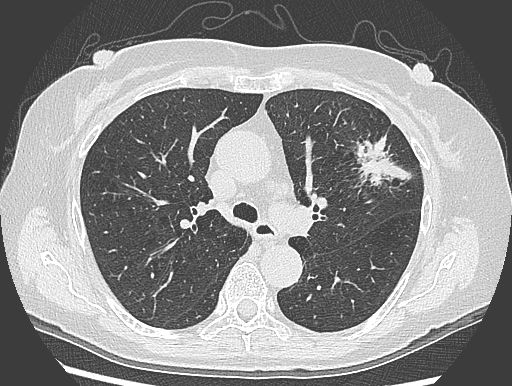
CT of the chest, axial slice, lung window (level -600, width 1600 HU).
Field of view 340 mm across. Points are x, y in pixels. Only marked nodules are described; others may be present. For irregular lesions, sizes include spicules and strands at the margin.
There is an irregular solid mass in the left upper lobe, measuring about 3.9 x 3.3 cm. It lies at (373, 159).